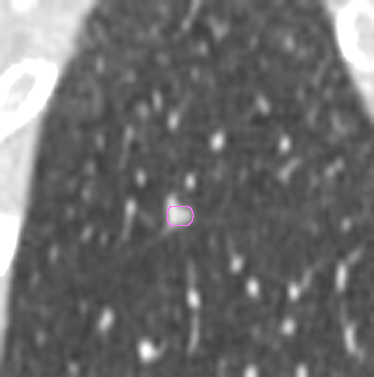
Thoracic CT, magnified coronal reconstruction, lung window settings.
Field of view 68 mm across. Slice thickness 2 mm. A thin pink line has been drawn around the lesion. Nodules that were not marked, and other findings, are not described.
There is a nodule in the lung, measuring about 4 mm.